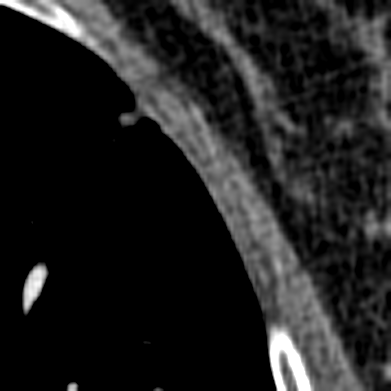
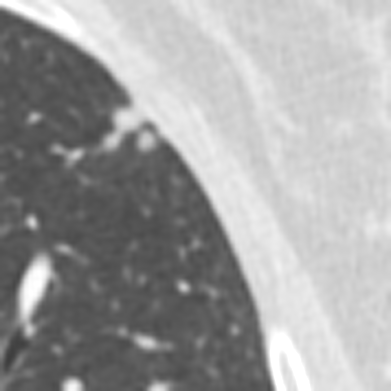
CT of the chest, enlarged axial image, mediastinal window, then lung window.
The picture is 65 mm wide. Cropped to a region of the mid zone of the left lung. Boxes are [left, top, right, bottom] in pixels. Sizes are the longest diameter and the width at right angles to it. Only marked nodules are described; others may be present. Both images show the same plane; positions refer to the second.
- Findings: This slice shows an irregular nodule or cluster of touching nodules of about 9 by 5 mm in the left mid zone, against the costal pleura.
- Position: Its bounding box is [105, 105, 157, 152].